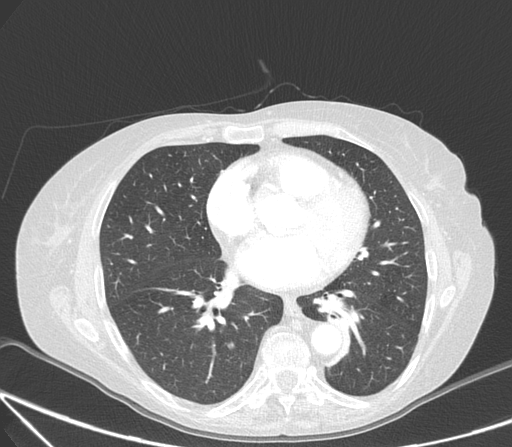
Thoracic CT, contrast-enhanced, transverse slice, lung window.
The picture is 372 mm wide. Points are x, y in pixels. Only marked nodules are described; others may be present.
FINDINGS: This slice shows a solid pulmonary nodule of about 6 mm in the right lower lobe, posterior. Position: (231, 346).